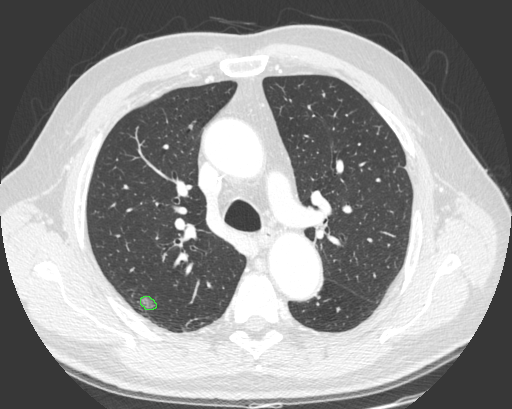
CT of the lungs, contrast-enhanced, transverse slice, lung window.
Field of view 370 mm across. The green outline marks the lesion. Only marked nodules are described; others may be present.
FINDINGS: There is a subsolid pulmonary nodule in the right lung, posterior, close to the pleura, measuring about 1.2 x 0.8 cm.